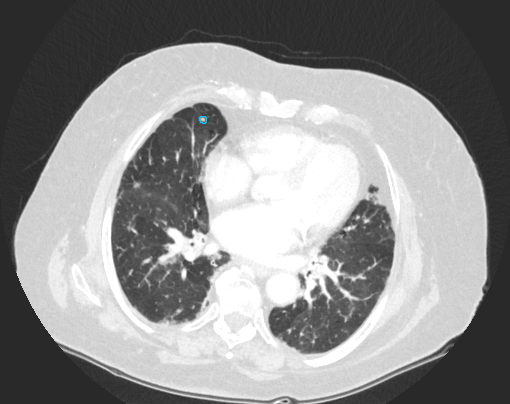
CT of the chest with intravenous contrast, transverse slice, lung window.
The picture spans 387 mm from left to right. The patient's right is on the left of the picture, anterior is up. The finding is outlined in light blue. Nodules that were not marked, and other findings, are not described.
On this image: A nodule is seen in the right lung, anteriorly; it measures about 5 mm on this slice.
Conclusion: Right lung: nodule, 5 mm.